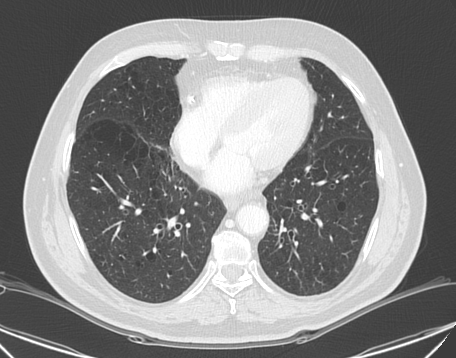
CT of the lungs, contrast-enhanced, series of five axial images, cranial to caudal, lung window.
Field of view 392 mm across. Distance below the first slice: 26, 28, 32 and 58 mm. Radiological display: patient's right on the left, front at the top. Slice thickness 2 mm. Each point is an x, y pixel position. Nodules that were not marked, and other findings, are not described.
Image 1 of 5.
No marked nodule on this slice.
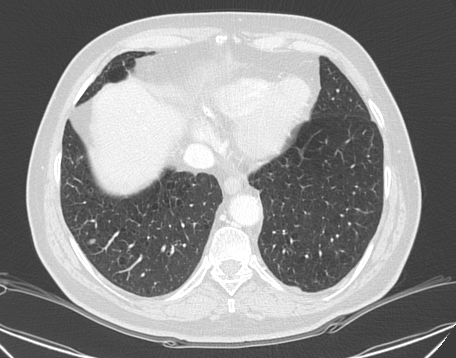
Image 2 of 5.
Solid nodule in the basal zone of the right lung, posteriorly, about 6 mm. This slice passes near its upper edge. It lies at (93, 242).
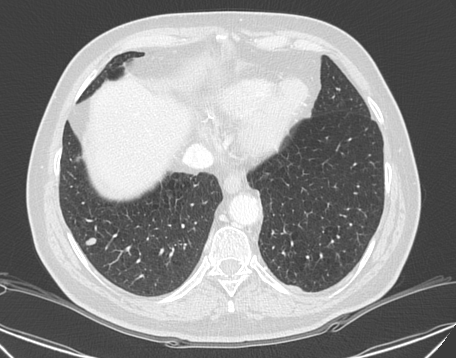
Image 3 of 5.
It measures about 8 x 5 mm on this slice. Location on the image: (91, 242).
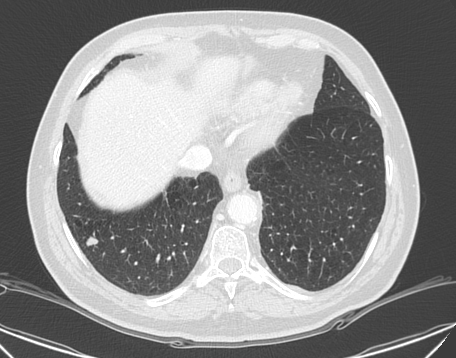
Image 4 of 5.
About 9 x 6 mm here. It lies at (91, 241).
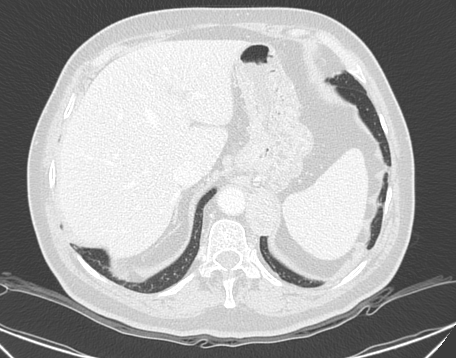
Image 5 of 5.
No marked nodule on this slice.
Impression: Solid nodule in the right basal lung. It is 9 x 6 mm at its widest and spans 8 mm craniocaudally.